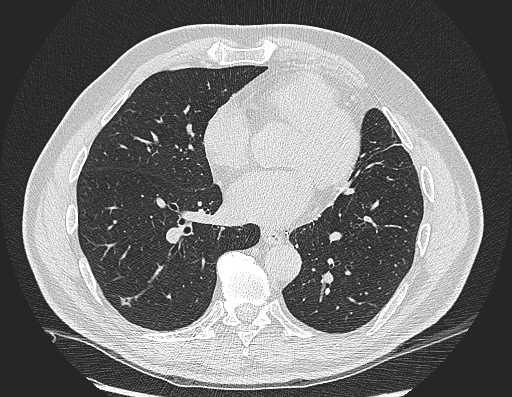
CT of the lungs, axial slice, lung window (level -500, width 1500 HU).
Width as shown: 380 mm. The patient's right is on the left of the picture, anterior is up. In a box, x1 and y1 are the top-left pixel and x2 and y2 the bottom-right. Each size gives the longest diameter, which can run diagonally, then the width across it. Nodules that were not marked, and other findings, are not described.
This slice shows a nodule of about 0.9 x 0.6 cm in the right lung, posterior, subpleural. It lies within x1=122 y1=297 x2=132 y2=306.